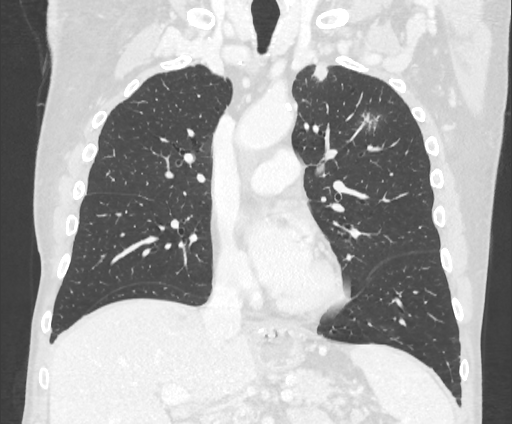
Thoracic CT with intravenous contrast, coronal reformat, lung window.
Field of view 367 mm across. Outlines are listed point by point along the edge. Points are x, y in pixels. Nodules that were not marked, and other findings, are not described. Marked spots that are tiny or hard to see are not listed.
There is a solid nodule in the left upper lobe, measuring about 12 by 12 mm. Its outline runs through (317, 64) (313, 75) (318, 78) (326, 77) (328, 71) (327, 67).